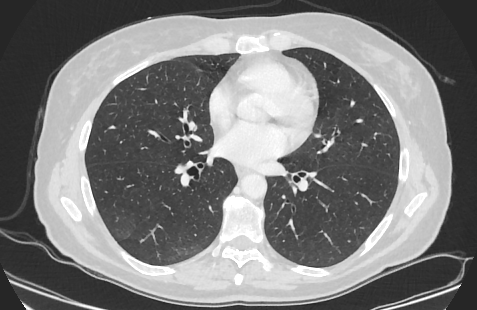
Chest CT with intravenous contrast, seven axial slices from top to bottom, lung window.
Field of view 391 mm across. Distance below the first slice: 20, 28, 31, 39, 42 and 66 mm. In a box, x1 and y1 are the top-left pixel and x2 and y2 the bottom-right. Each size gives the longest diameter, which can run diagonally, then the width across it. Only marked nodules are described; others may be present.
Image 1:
No nodule is recorded at this level.
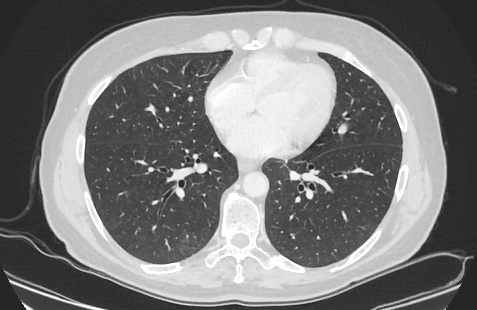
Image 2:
Solid nodule in the left lower zone, about 0.9 x 0.6 cm. Location on the image: x1=339 y1=125 x2=346 y2=135.
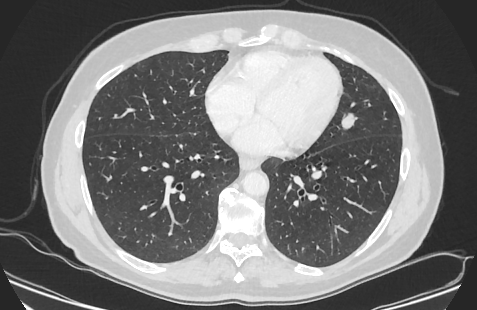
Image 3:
About 1.2 x 0.8 cm here. It is dense throughout, with no ground-glass part. Position: x1=342 y1=114 x2=353 y2=127.
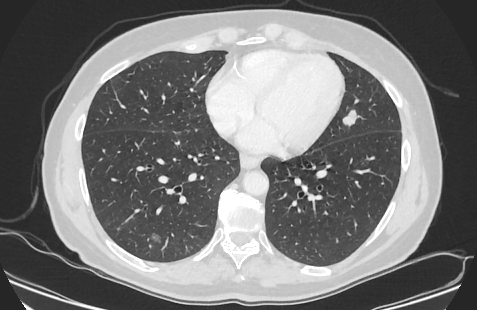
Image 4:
At this level it is about 1.3 x 0.9 cm. It is largest on this slice. Position: x1=343 y1=111 x2=356 y2=125.
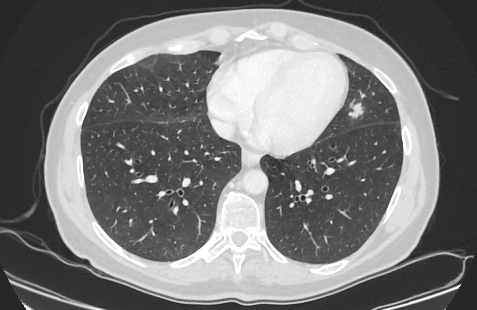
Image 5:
It measures about 1.0 x 0.6 cm on this slice. It is larger on the slices above. Its bounding box is x1=354 y1=105 x2=360 y2=115.
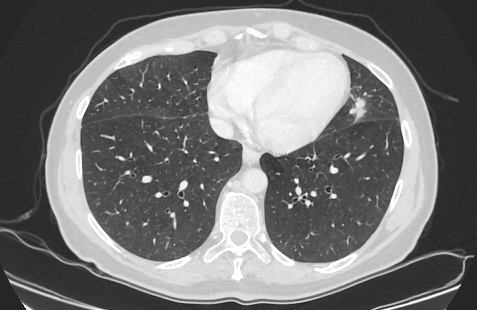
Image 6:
At this level it is about 1.4 x 0.8 cm. It lies within x1=357 y1=100 x2=365 y2=117.
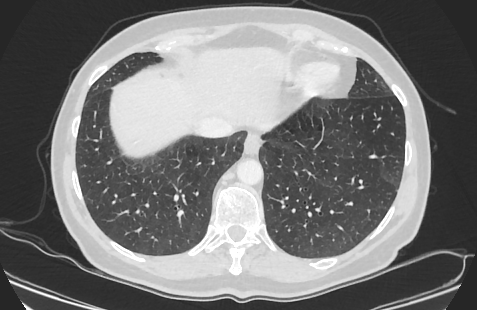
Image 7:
No marked nodule on this slice.
Summary: Solid nodule in the left lower lung. It measures 1.3 x 0.9 cm on its widest slice and 31 mm from top to bottom, volume about 1.8 mL.